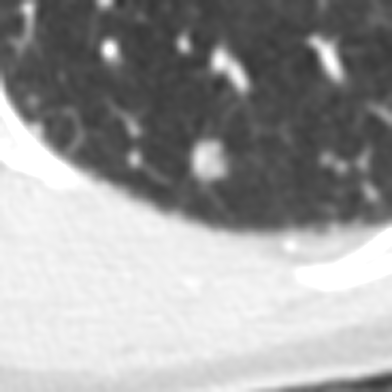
CT of the chest, targeted transverse slice, lung window settings.
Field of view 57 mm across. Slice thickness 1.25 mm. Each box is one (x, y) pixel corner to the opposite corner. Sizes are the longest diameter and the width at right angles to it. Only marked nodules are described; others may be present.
{"findings": "This slice shows a solid nodule of about 0.6 x 0.6 cm in the lung, peripheral.", "position": "(192, 136) to (225, 178).", "impression": "Solid nodule in the lung, mean diameter 0.6 cm."}